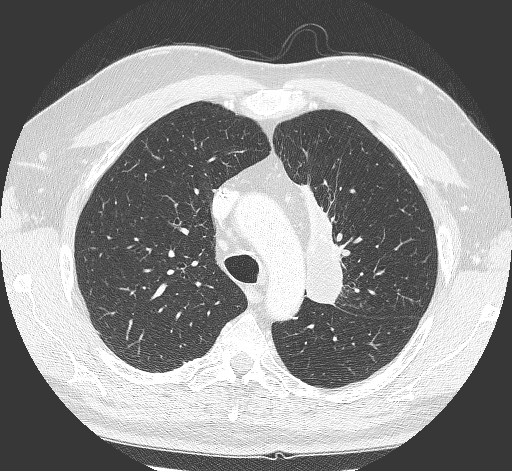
Thoracic CT, transverse slice, lung window (level -600, width 1500 HU).
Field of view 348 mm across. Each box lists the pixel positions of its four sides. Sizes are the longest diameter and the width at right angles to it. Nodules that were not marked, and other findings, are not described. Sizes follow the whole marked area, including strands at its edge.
Solid mass in the left upper zone, about 83 x 29 mm. Location on the image: left=300, top=186, right=342, bottom=304.